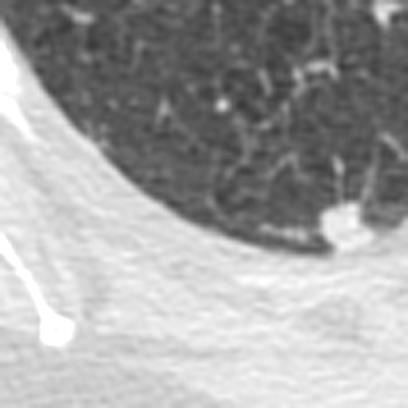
CT of the chest, targeted axial image, lung window settings.
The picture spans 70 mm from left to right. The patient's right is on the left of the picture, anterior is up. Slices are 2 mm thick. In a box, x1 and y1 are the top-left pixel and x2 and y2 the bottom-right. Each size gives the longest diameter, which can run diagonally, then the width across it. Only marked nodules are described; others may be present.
Description: There are two pulmonary nodules on this slice. (1) 0.4 x 0.2 cm nodule, within x1=287 y1=234 x2=309 y2=245. (2) 1.0 x 0.8 cm solid nodule, within x1=318 y1=206 x2=373 y2=251.
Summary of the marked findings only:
Multiple pulmonary nodules, up to 1.0 cm here.